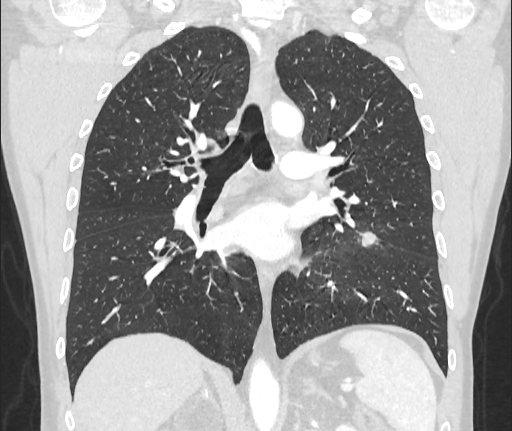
CT of the chest, coronal reconstruction, lung window.
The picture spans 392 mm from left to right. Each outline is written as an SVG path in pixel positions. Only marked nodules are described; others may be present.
This plane shows a solid nodule of about 14 x 12 mm in the left lung. Its edge follows M360 234L363 237L362 244L364 246L368 244H373L377 240L376 235L372 232H365Z.